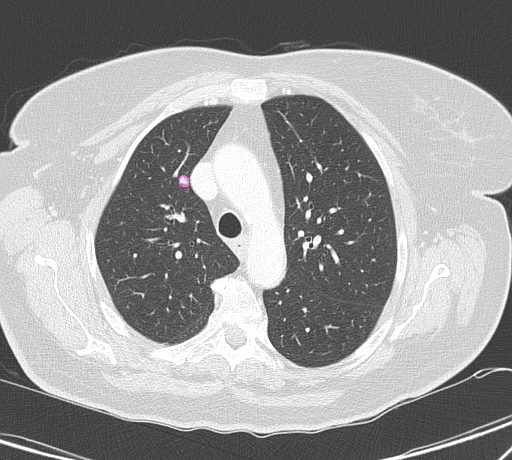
Chest CT with intravenous contrast, axial slice, lung window (level -600, width 1600 HU).
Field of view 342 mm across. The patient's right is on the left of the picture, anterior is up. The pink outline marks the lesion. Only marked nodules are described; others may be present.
Description: This slice shows a nodule of about 6 mm in the right upper lung.